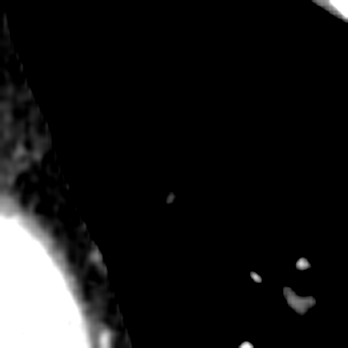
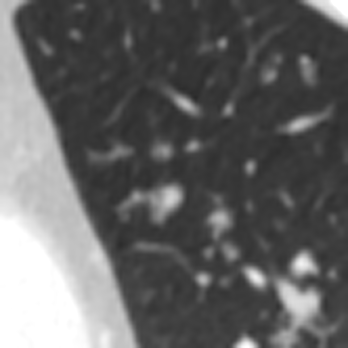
Chest CT, magnified axial image, mediastinal window, then lung window.
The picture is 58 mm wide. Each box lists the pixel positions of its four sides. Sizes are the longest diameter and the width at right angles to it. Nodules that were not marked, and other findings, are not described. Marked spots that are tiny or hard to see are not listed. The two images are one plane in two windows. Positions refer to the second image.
Description: A nodule is seen in the lung, surrounded by aerated lung; it measures about 0.7 x 0.4 cm on this slice. Its bounding box is left=155, top=189, right=183, bottom=225.
Impression: Nodule in the lung, mean diameter 0.6 cm.